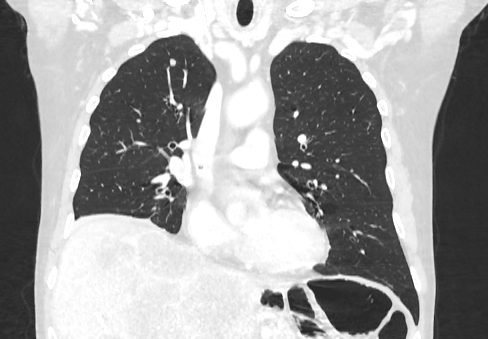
CT of the lungs with intravenous contrast, coronal reformat, lung window settings.
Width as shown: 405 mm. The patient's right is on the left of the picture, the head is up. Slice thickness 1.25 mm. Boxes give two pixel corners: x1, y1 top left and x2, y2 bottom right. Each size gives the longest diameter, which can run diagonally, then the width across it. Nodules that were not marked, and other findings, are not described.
Description: Solid pulmonary nodule in the right upper lobe, about 6 mm. It is dense throughout, with no ground-glass part. Position: x1=170 y1=59 x2=176 y2=65.
Conclusion: Right upper lobe: solid pulmonary nodule, 6 mm.